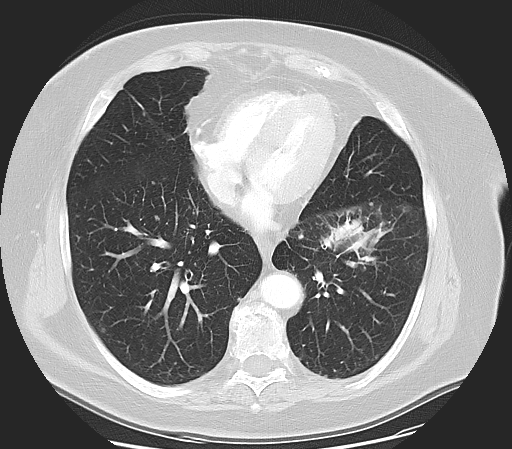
CT of the chest, axial slice, lung window (level -500, width 1500 HU).
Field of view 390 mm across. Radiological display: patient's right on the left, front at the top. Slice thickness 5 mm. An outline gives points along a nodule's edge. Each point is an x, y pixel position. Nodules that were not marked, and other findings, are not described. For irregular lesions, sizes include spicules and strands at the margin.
At least seven lesions are seen on this slice. (1) Nodule, 4 mm, in the right lower lung, posterior, peripheral, at (104, 330). (2) 3 mm nodule in the right lower zone, away from the chest wall, at (153, 183). (3) 4 mm nodule in the lower zone of the right lung, surrounded by aerated lung, at (157, 218). (4) Nodule, 3 mm, in the lower zone of the right lung, posteriorly, at (175, 364). (5) 2 mm nodule, posteriorly, at (238, 299). (6) Irregular mass or group of merging nodules, 34 by 15 mm, in the left lung, outline 360,219 352,220 350,225 346,224 341,228 332,228 331,236 324,240 324,244 331,249 330,242 333,242 334,235 338,240 363,230. (7) Nodule, 3 mm, in the left lower zone, surrounded by aerated lung, at (371, 204).